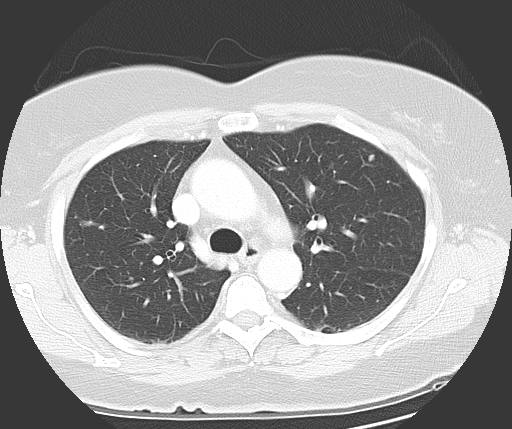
Thoracic CT, transverse slice, lung window (level -600, width 1500 HU).
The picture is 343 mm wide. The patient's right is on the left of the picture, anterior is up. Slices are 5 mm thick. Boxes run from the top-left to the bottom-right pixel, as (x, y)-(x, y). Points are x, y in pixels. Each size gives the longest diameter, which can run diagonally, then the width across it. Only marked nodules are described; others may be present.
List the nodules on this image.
This slice shows four pulmonary nodules. (1) Pulmonary nodule, 6 x 4 mm, in the right upper zone, within (83, 221)-(92, 227). (2) 4 mm pulmonary nodule in the right upper zone, surrounded by aerated lung, within (128, 276)-(134, 281). (3) 3 mm pulmonary nodule in the right upper zone, surrounded by aerated lung, at (141, 264). (4) Pulmonary nodule, 5 mm, in the left upper lung, anterior, close to the pleura, at (371, 158).